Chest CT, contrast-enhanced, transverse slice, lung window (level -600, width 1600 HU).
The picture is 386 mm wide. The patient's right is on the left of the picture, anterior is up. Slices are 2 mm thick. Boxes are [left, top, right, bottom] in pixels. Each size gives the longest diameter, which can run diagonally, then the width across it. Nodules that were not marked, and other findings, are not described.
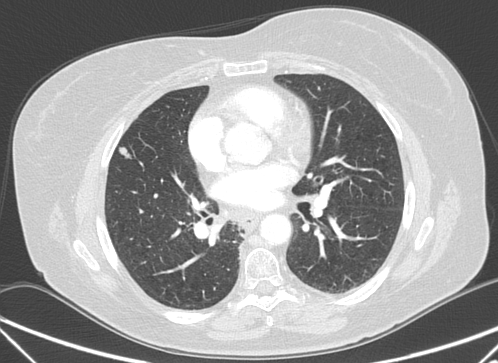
On this image: This slice shows a nodule of about 6 mm in the mid zone of the right lung, peripheral. It lies within [120, 148, 129, 157].
Conclusion: Nodule in the right mid zone, mean diameter 5 mm.